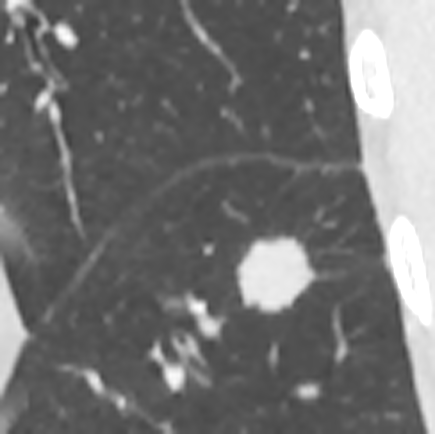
Thoracic CT, targeted coronal reconstruction, lung window.
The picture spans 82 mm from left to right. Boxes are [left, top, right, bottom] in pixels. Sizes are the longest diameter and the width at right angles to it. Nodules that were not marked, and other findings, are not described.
A solid nodule is seen in the lung; it measures about 16 by 14 mm on this plane. It is of uniform soft-tissue density and hides the vessels within it. Its bounding box is [238, 238, 316, 311].